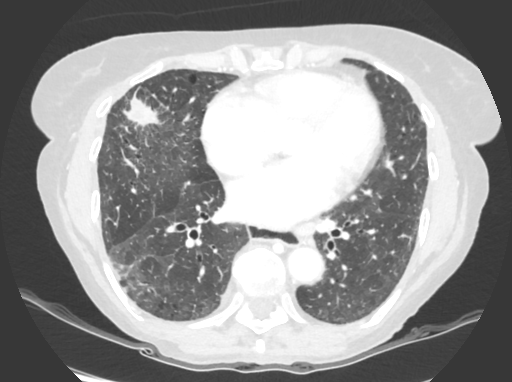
CT of the chest with intravenous contrast, transverse slice, lung window (level -600, width 1500 HU).
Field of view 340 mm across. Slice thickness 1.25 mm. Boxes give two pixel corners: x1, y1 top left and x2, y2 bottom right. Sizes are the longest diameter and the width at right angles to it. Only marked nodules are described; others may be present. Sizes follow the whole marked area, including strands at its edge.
On this image: A lobulated or irregular solid nodule is seen in the right lower zone, anterior; it measures about 2.4 x 1.6 cm on this slice. It is of uniform soft-tissue density and hides the vessels within it. Position: x1=124 y1=94 x2=157 y2=125.